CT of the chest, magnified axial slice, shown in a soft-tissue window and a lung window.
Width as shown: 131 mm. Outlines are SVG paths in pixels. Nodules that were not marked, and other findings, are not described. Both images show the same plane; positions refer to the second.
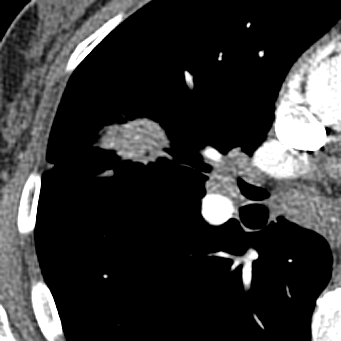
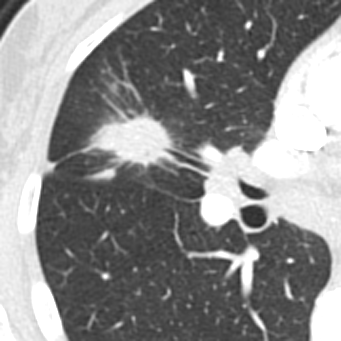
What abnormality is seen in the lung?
A solid mass is seen in the lung, away from the chest wall; it measures about 31 by 21 mm on this slice.
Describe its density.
It is dense throughout, with no ground-glass part. On the soft-tissue window it remains visible, about 40 HU.
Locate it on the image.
Outline: M97 130L101 145L109 148L121 163H136L146 167L172 159V156L165 151L170 147L163 128L150 116L140 114L122 126L111 119Z.